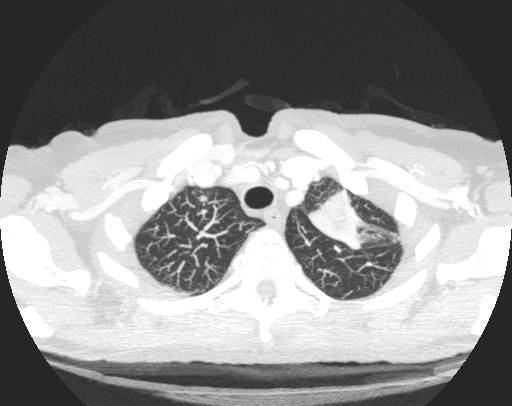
Thoracic CT, axial maximum intensity projection, 10 mm slab, lung window settings.
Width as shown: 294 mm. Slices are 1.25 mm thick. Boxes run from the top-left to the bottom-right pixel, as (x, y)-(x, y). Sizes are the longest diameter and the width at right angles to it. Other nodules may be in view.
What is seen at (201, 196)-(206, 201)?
Lung nodule in the right upper lobe, anteriorly, about 4 mm.
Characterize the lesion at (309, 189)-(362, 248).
Solid mass in the left upper lobe, about 35 x 28 mm.